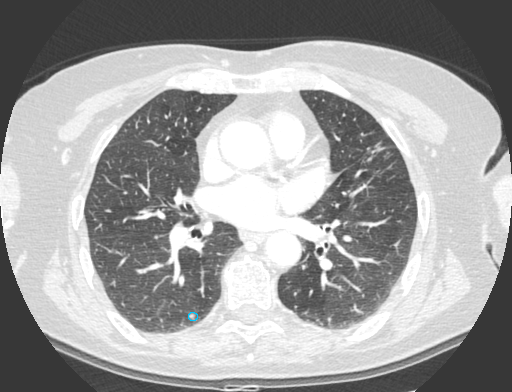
Chest CT with intravenous contrast, transverse slice, lung window settings.
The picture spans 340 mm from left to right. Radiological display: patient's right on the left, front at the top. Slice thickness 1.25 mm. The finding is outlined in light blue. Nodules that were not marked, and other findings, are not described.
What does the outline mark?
This slice shows a nodule of about 5 mm in the right lung, posterior, peripheral.
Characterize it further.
It lies about 4 mm from the chest wall pleura.